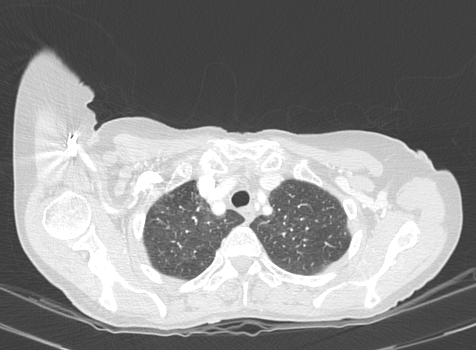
CT of the chest with intravenous contrast, five axial slices from top to bottom, lung window settings.
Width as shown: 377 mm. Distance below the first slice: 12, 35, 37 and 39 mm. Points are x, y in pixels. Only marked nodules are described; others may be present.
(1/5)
This slice shows a pulmonary nodule of about 0.2 x 0.2 cm in the left upper lung, in contact with the chest wall pleura. Location on the image: (346, 234).
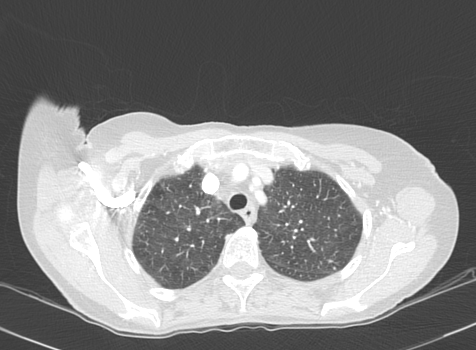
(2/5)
This slice shows a pulmonary nodule of about 0.3 x 0.3 cm in the left upper zone, posterior, against the costal pleura. It lies at (334, 268).
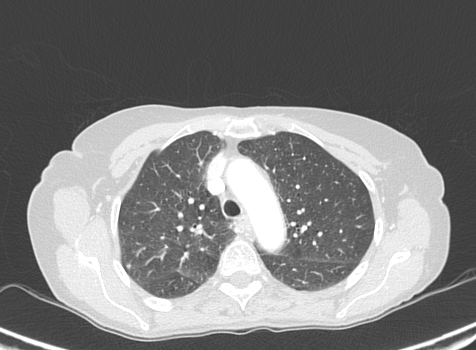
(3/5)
There is a pulmonary nodule in the right upper lung, posterior, close to the pleura, measuring about 0.4 x 0.4 cm. Location on the image: (129, 265).
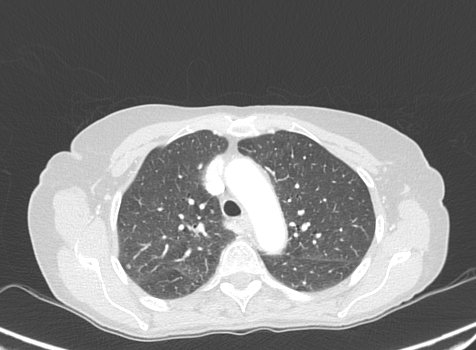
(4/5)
This slice shows a pulmonary nodule of about 0.5 x 0.4 cm in the right upper zone, posterior, subpleural. It lies about 2 mm from the chest wall pleura. Location on the image: (129, 266).
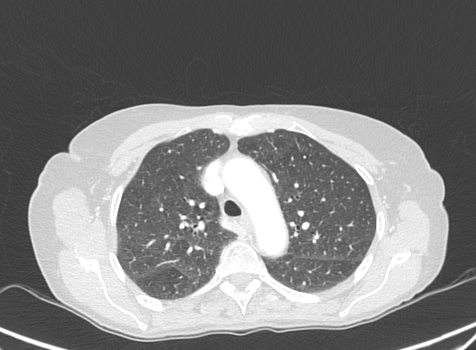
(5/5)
A pulmonary nodule is seen in the right upper zone, anterior, subpleural; it measures about 0.4 x 0.3 cm on this slice. Distance to the pleura is about 6 mm. Location on the image: (169, 151).
Conclusion: Multiple pulmonary nodules in both lungs.